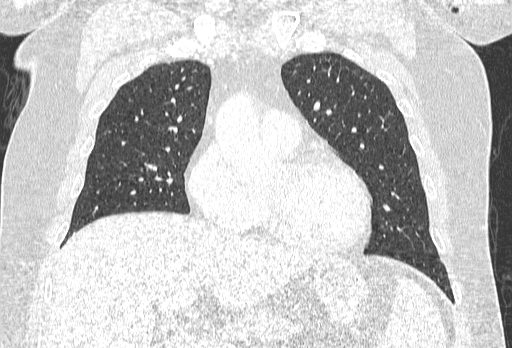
Chest CT, contrast-enhanced, coronal reformat, lung window (level -600, width 1500 HU).
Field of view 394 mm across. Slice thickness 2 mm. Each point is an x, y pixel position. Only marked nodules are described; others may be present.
A nodule is seen in the right mid lung; it measures about 0.4 x 0.2 cm on this plane. It lies at (123, 143).